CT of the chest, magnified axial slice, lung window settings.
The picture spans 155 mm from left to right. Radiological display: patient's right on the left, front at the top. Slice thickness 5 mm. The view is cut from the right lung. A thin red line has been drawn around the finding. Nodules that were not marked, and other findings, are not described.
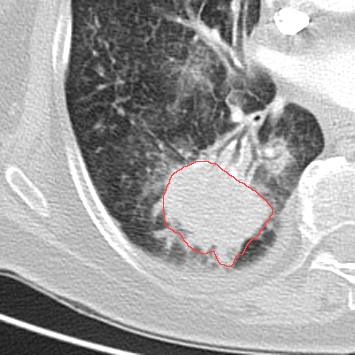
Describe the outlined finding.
There is a solid mass in the right lung, measuring about 4.7 x 4.5 cm.
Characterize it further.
It is dense throughout, with no ground-glass part.